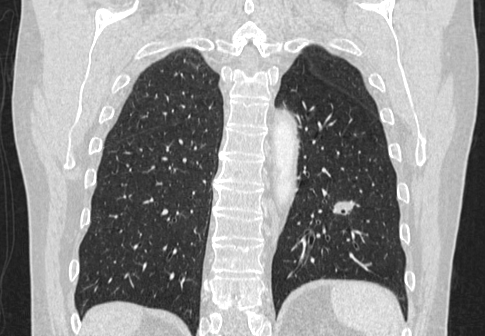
CT of the chest with intravenous contrast, coronal reconstruction, lung window settings.
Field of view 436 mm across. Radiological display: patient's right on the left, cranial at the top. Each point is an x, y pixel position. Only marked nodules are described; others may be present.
Findings: A solid nodule is seen in the left lower lobe; it measures about 18 by 14 mm on this plane. Location on the image: (342, 207).